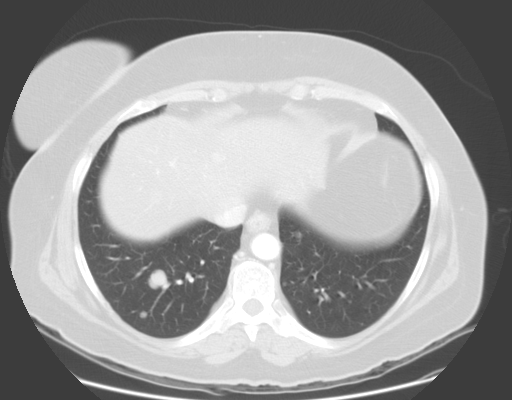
CT of the chest with intravenous contrast, axial slice, lung window.
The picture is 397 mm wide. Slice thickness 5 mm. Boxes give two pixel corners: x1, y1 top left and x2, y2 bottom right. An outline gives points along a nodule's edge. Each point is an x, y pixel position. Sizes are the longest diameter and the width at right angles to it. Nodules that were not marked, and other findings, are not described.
{"findings": "There are two pulmonary nodules on this slice. (1) 6 mm nodule in the right lower lung, posteriorly, within x1=140 y1=311 x2=147 y2=317. (2) Solid nodule, 16 x 14 mm, in the lower zone of the right lung, posterior, outline 160,269 155,271 149,278 149,284 154,288 162,285 167,281 164,272.", "impression": "Two pulmonary nodules in the right lung, the largest 16 mm on this slice."}